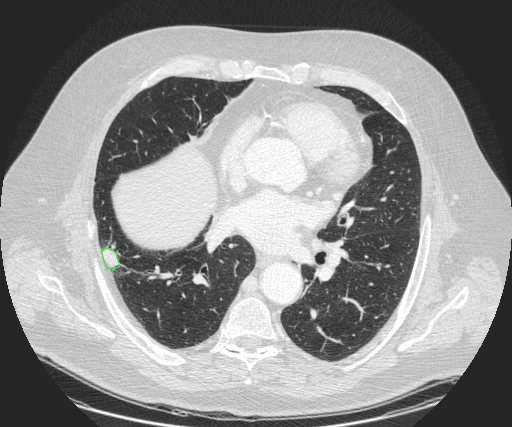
CT of the chest, transverse slice, lung window (level -500, width 1500 HU).
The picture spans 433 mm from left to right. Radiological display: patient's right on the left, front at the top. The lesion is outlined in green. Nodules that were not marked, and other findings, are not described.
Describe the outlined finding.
There is a solid nodule in the right lower lobe, against the costal pleura, measuring about 18 by 12 mm.
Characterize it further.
It is of uniform soft-tissue density and hides the vessels within it.